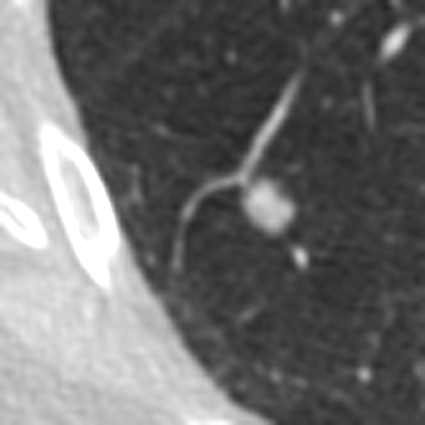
Chest CT, five enlarged axial slices from top to bottom, lung window (level -450, width 1500 HU).
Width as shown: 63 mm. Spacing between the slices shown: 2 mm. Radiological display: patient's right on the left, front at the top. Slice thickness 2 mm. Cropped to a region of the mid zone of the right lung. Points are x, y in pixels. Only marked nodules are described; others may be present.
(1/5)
Solid nodule in the mid zone of the right lung, about 0.9 x 0.8 cm. It lies at (267, 208).
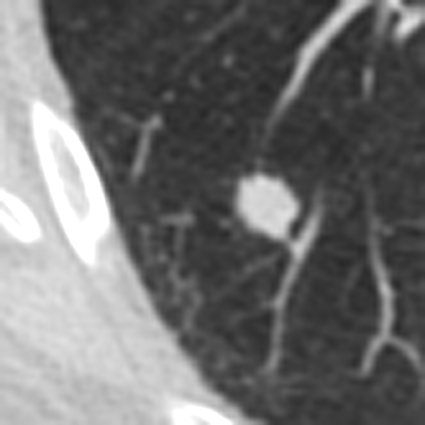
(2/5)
A solid nodule is seen in the right mid lung, surrounded by aerated lung; it measures about 1.1 x 0.9 cm on this slice.
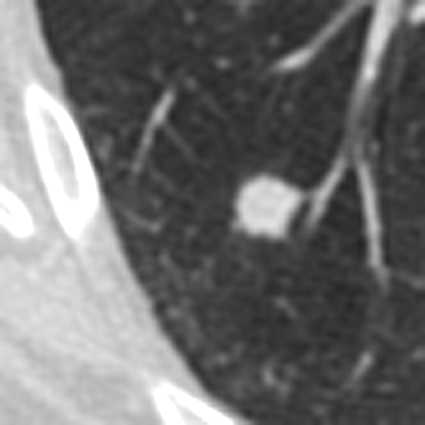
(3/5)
A round solid nodule is seen in the mid zone of the right lung, away from the chest wall; it measures about 1.1 x 1.0 cm on this slice.
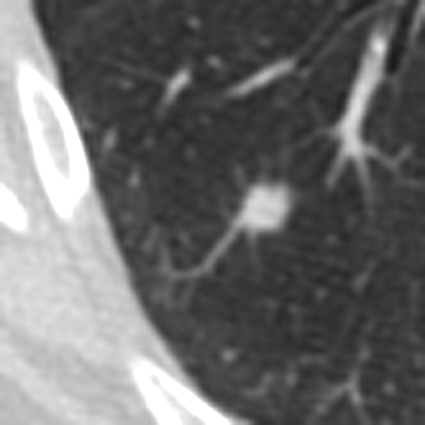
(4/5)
There is a solid nodule in the mid zone of the right lung, measuring about 1.0 x 0.8 cm. It lies at (266, 208).
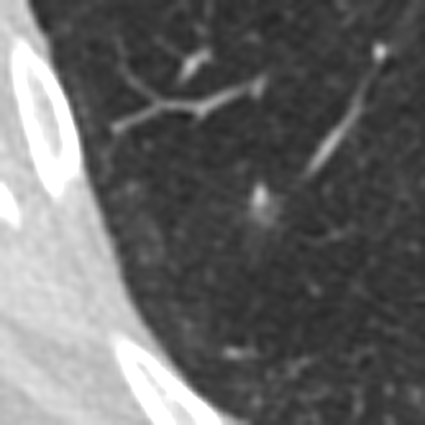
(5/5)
There is a solid nodule in the right mid lung, measuring about 0.5 x 0.4 cm. This slice passes near its lower edge. Location on the image: (268, 209).
Conclusion: Solid nodule in the right mid zone. It measures 1.1 x 1.0 cm on its widest slice and 10 mm from top to bottom, volume about 560 mm³.